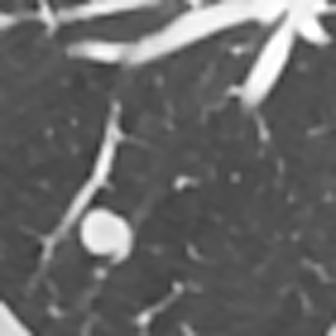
Thoracic CT, transverse slice, magnified, lung window (level -600, width 1500 HU).
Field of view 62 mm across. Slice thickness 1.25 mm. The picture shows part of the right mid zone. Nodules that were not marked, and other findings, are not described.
- Findings: Solid nodule in the right mid zone, surrounded by aerated lung, about 11 by 9 mm.
- Impression: 11 mm solid nodule in the right mid lung.